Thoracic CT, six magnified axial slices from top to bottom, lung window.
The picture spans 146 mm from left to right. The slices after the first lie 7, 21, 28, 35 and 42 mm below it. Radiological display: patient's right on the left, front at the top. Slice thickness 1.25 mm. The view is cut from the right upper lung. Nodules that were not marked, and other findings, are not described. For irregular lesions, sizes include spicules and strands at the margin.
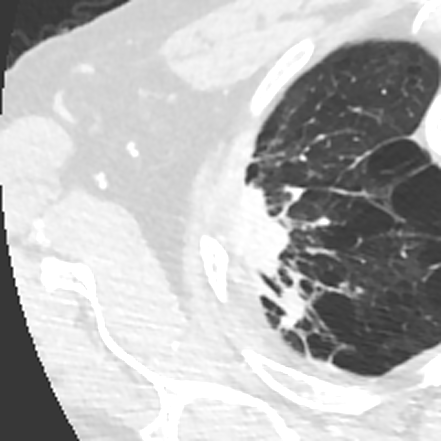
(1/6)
Solid mass in the right upper zone, about 52 x 19 mm. It is larger on the slices below.
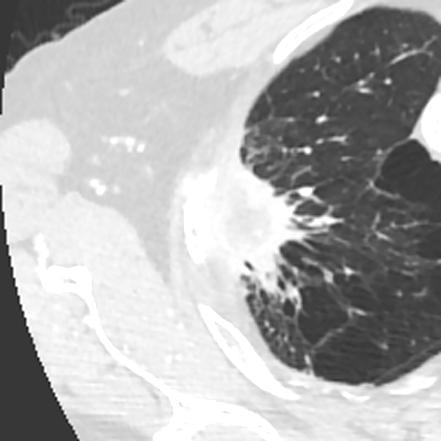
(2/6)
It measures about 52 x 39 mm on this slice.
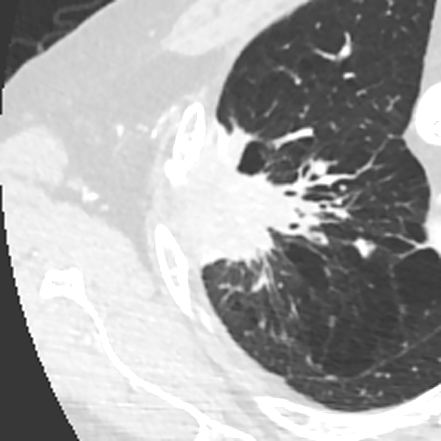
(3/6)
The mass measures about 50 x 45 mm here.
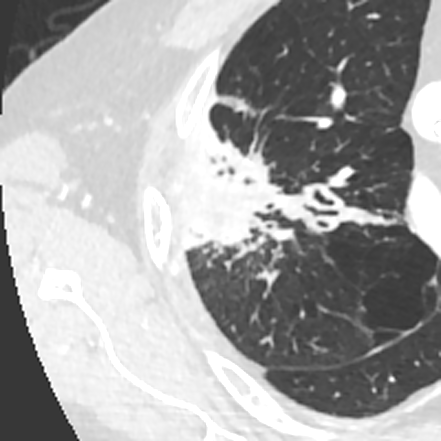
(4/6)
The mass measures about 50 x 40 mm here.
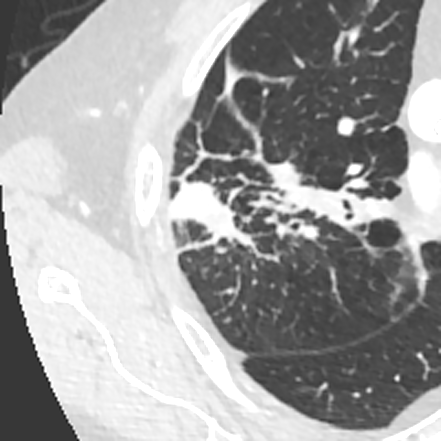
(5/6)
The mass measures about 31 x 17 mm here. It is larger on the slices above.
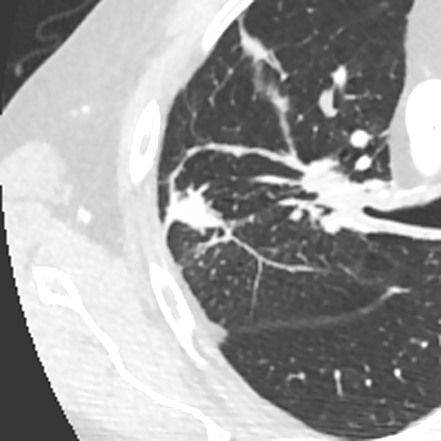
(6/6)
The mass measures about 21 x 14 mm here. It is larger on the slices above.
Conclusion: Solid mass in the right upper lung, up to 52 mm on these images.